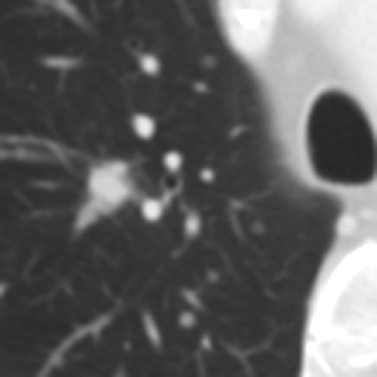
Thoracic CT, axial image, magnified, lung window.
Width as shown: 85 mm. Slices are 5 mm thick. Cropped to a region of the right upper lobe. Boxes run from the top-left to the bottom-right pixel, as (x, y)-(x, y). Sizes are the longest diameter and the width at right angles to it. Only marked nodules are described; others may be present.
{"findings": "This slice shows five pulmonary nodules. (1) Solid lung nodule, 13 x 9 mm, in the right upper lobe, within (90, 163)-(130, 213). (2) 4 mm lung nodule in the right lung, away from the chest wall, within (180, 315)-(196, 328). (3) Lung nodule, 4 mm, in the right lung, within (201, 56)-(217, 72). (4) Lung nodule, 3 mm, in the right lung, away from the chest wall, within (211, 270)-(219, 282). (5) 3 mm lung nodule in the right lung, away from the chest wall, within (256, 225)-(265, 234).", "impression": "Multiple pulmonary nodules, up to 13 mm here."}